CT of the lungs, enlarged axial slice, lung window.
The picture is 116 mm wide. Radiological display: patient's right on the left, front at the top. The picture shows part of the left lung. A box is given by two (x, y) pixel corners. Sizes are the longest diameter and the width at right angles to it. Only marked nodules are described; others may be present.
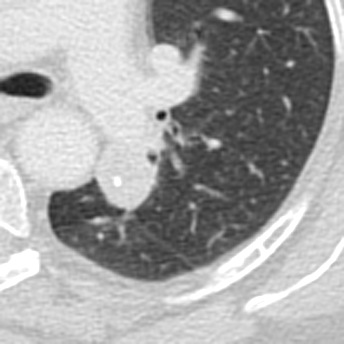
Description: This slice shows a solid nodule of about 25 by 22 mm in the left lung. Its bounding box is (94, 144)-(159, 213).
Summary: Solid nodule in the left lung, 25 mm.